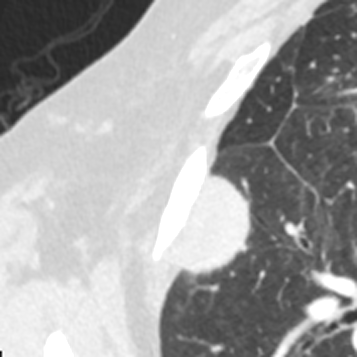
CT of the chest, enlarged transverse slice, lung window settings.
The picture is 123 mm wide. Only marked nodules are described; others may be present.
A solid mass is seen in the lung, in contact with the chest wall pleura; it measures about 3.5 x 2.8 cm on this slice. It is of uniform soft-tissue density and hides the vessels within it.